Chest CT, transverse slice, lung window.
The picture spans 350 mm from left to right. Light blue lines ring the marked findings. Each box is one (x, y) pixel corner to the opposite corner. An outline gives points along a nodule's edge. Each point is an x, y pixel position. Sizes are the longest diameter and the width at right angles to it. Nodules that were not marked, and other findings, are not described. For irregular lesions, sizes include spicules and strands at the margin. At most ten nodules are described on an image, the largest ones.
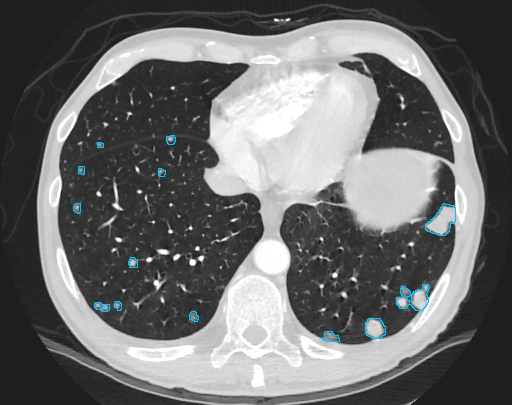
Findings: This slice shows many nodules. (1) 0.6 x 0.4 cm lung nodule in the right lower lung, peripheral, at (77, 207). (2) 1.0 x 0.5 cm cluster of touching nodules or irregular nodule in the right lower lung, posterior, abutting the pleura, within (95, 303) to (108, 310). (3) 0.5 x 0.4 cm lung nodule in the right lower zone, posteriorly, at (117, 304). (4) 0.6 x 0.6 cm lung nodule in the right lower zone, posterior, surrounded by aerated lung, within (129, 258) to (136, 266). (5) Lung nodule, 0.6 x 0.5 cm, in the lower zone of the right lung, anteriorly, surrounded by aerated lung, within (167, 136) to (174, 143). (6) Lung nodule, 0.6 x 0.5 cm, in the right lower zone, posterior, within (190, 312) to (197, 320). (7) 1.1 x 0.6 cm lung nodule in the left lower lung, posteriorly, outline 323,338 327,340 338,340 337,336 334,336 331,332 326,332 325,337. (8) Lung nodule, 1.4 x 1.4 cm, in the left lower zone, posteriorly, against the costal pleura, outline 369,319 366,323 367,334 373,337 378,337 383,334 384,327 379,319. (9) Cluster of touching nodules or irregular nodule, 2.4 x 2.0 cm, in the lower zone of the left lung, posterior, abutting the pleura, outline 427,285 414,292 409,303 405,298 409,292 402,287 401,292 405,297 397,298 397,303 400,307 411,303 416,309 421,309 427,301. (10) Solid lung nodule, 2.4 x 1.7 cm, in the left lower lobe, in contact with the chest wall pleura, outline 454,208 452,206 444,204 437,215 426,225 426,228 433,232 444,234 448,230 449,223 453,222 454,220.
IMPRESSION: Multiple pulmonary nodules in both lungs, up to 2.4 cm here.